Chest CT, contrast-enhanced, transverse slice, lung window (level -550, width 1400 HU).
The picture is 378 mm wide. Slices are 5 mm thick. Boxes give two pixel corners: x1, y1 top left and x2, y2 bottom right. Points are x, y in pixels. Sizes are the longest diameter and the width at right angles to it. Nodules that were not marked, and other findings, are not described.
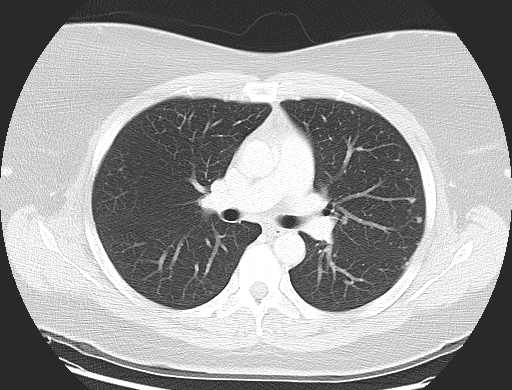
{"findings": "Five nodules are seen on this slice. (1) 4 mm nodule in the left mid lung, anteriorly, subpleural, at (352, 111). (2) 4 x 2 mm nodule in the left mid zone, posteriorly, at (405, 259). (3) 7 x 3 mm nodule in the mid zone of the left lung, posteriorly, in contact with the chest wall pleura, within x1=402 y1=263 x2=408 y2=269. (4) 5 mm nodule in the left mid zone, close to the pleura, within x1=409 y1=197 x2=415 y2=203. (5) 5 mm nodule in the left mid lung, peripheral, at (419, 220).", "impression": "Five pulmonary nodules in the left lung, the largest 7 mm on this slice."}